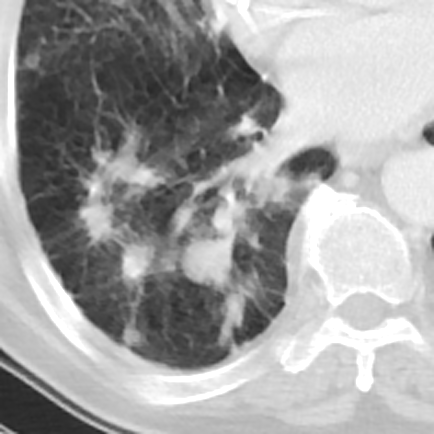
CT of the lungs, targeted axial image, lung window.
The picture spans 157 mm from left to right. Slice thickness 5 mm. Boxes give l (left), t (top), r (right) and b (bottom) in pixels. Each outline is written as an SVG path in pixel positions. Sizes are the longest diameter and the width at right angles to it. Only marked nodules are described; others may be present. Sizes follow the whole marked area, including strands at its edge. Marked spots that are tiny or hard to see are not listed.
FINDINGS: This slice shows at least five lesions. (1) 7 mm nodule, within l=24, t=55, r=43, b=71. (2) 48 by 27 mm group of merging nodules or irregular mass, outline M139 123L115 157L92 150L96 172L86 180L83 210L91 246L113 239L111 203L101 200L106 183L154 188L161 180L137 154L144 135Z. (3) Nodule, 8 by 5 mm, within l=123, t=329, r=144, b=341. (4) Solid nodule, 19 by 15 mm, within l=118, t=243, r=159, b=289. (5) 66 by 30 mm group of merging nodules or irregular mass, within l=182, t=178, r=303, b=345.
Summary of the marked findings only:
Multiple pulmonary lesions, up to 66 mm here.